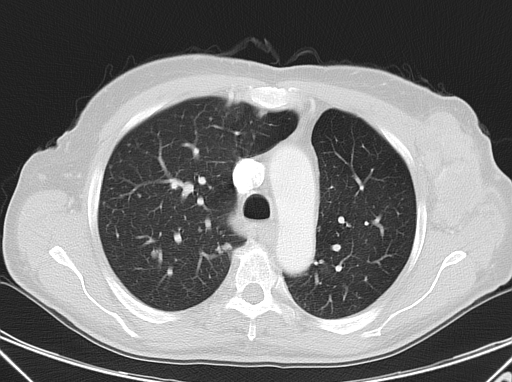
Thoracic CT, seven axial slices from top to bottom, lung window settings.
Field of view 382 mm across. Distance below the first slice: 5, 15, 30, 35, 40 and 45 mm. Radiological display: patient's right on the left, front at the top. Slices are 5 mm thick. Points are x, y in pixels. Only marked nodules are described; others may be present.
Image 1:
This slice shows three pulmonary nodules. (1) 6 mm nodule in the right lung, posteriorly, surrounded by aerated lung, at (154, 255). (2) 6 mm nodule in the right lung, at (226, 247). (3) 9 x 6 mm nodule, anterior, at (260, 114).
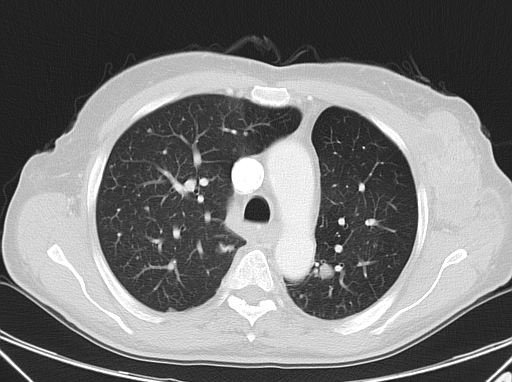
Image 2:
Five nodules are seen on this slice. (1) Nodule, 4 mm, in the right lung, anterior, peripheral, at (150, 130). (2) Nodule, 6 mm, in the right lung, at (230, 248). (3) 5 mm nodule, anterior, surrounded by aerated lung, at (245, 133). (4) Nodule, 6 mm, in the left upper lung, posteriorly, against the mediastinum or hilum, at (314, 270). (5) 14 x 12 mm solid nodule in the left upper lung, posteriorly, at (327, 271).
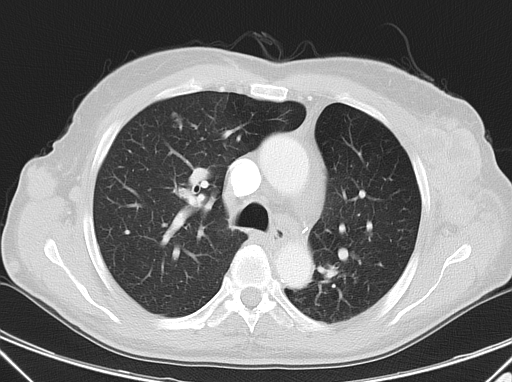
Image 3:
This slice shows two pulmonary nodules. (1) 12 x 7 mm nodule in the right lung, anteriorly, at (178, 119). (2) 10 x 6 mm solid nodule in the left upper lung, posterior, at (331, 275).
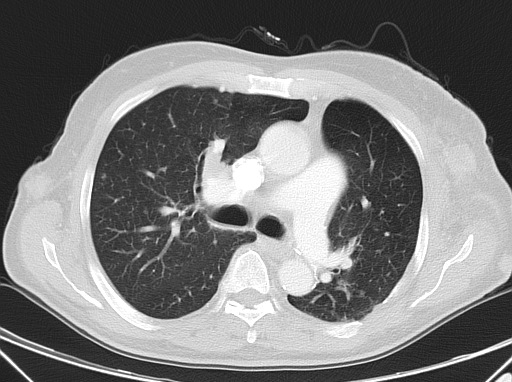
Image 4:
This slice shows two pulmonary nodules. (1) Nodule, 4 mm, in the right lung, close to the pleura, at (104, 175). (2) Nodule, 4 mm, in the right lung, anterior, subpleural, at (215, 100).
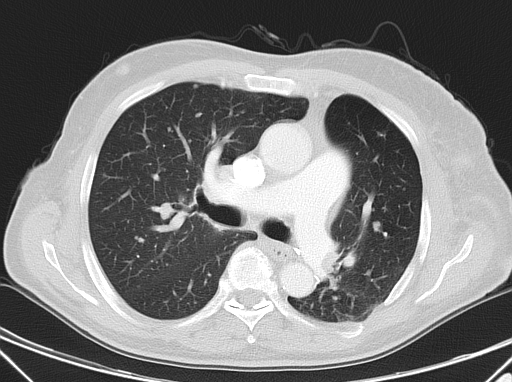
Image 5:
At least five nodules are seen on this slice. (1) 9 x 5 mm cluster of touching nodules or irregular nodule in the right lung, surrounded by aerated lung, at (140, 239). (2) Nodule, 4 mm, in the right lung, anterior, away from the chest wall, at (168, 129). (3) 5 mm nodule in the right lung, anterior, in contact with the chest wall pleura, at (196, 86). (4) 7 x 4 mm nodule in the left lung, posteriorly, away from the chest wall, at (369, 272). (5) Nodule, 10 x 8 mm, in the left mid zone, surrounded by aerated lung, at (376, 225).
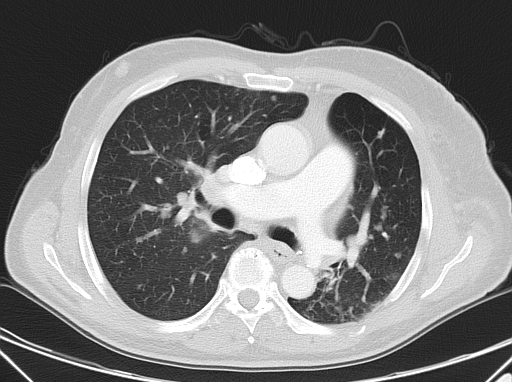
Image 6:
This slice shows eight pulmonary nodules. (1) 12 x 8 mm nodule in the right lung, surrounded by aerated lung, at (166, 213). (2) 11 x 7 mm nodule in the right lung, surrounded by aerated lung, at (183, 196). (3) Nodule, 5 mm, in the right lung, away from the chest wall, at (185, 250). (4) Nodule, 12 x 9 mm, in the right lung, away from the chest wall, at (193, 236). (5) Nodule, 4 mm, in the left mid lung, against the mediastinum or hilum, at (371, 237). (6) 6 mm nodule in the left mid lung, at (379, 228). (7) 12 x 7 mm nodule in the left mid lung, away from the chest wall, at (384, 210). (8) 6 x 4 mm nodule in the mid zone of the left lung, peripheral, at (398, 255).
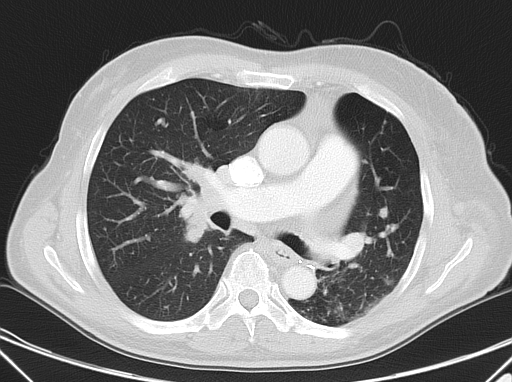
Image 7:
There are four pulmonary nodules on this slice. (1) Nodule, 7 mm, in the right lung, anteriorly, away from the chest wall, at (161, 122). (2) Nodule, 9 x 5 mm, in the left mid zone, posterior, at (350, 267). (3) 10 x 6 mm nodule in the mid zone of the left lung, surrounded by aerated lung, at (384, 211). (4) Nodule, 13 x 7 mm, in the left mid zone, away from the chest wall, at (394, 227).
IMPRESSION: Multiple pulmonary nodules in both lungs.